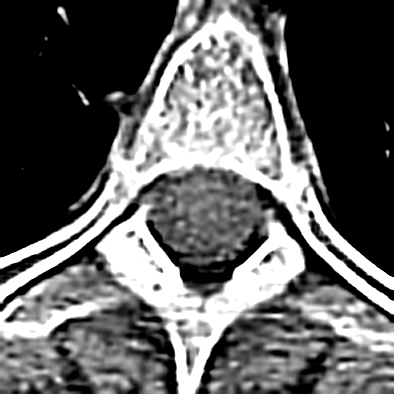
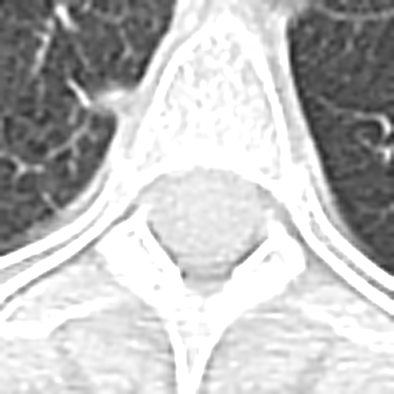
CT of the chest, enlarged transverse slice, shown in a soft-tissue window and a lung window.
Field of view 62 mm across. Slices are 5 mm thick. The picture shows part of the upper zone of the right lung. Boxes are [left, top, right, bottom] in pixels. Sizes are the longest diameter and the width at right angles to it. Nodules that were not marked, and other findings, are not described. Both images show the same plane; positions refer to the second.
This slice shows a nodule of about 6 mm in the right upper lung. Its bounding box is [93, 84, 131, 115].